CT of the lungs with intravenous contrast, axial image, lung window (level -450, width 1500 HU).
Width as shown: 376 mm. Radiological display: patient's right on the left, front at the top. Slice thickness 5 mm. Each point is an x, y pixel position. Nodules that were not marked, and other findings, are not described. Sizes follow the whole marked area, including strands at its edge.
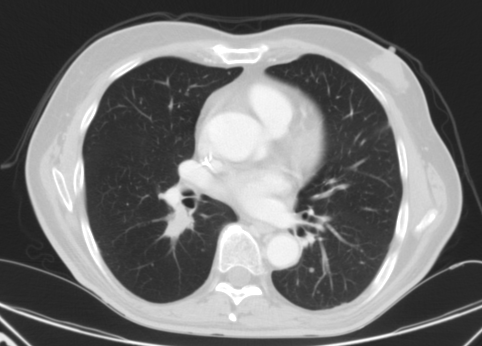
Findings: At least four lesions are seen on this slice. (1) Nodule, 6 mm, in the right mid zone, against the mediastinum or hilum, at (161, 197). (2) Irregular mass or group of merging nodules, 32 by 24 mm, in the right mid lung, at (179, 221). (3) Nodule, 3 mm, anterior, subpleural, at (228, 73). (4) 5 mm nodule in the left lung, posteriorly, surrounded by aerated lung, at (311, 270).
Summary: Multiple pulmonary lesions in both lungs, up to 32 mm here.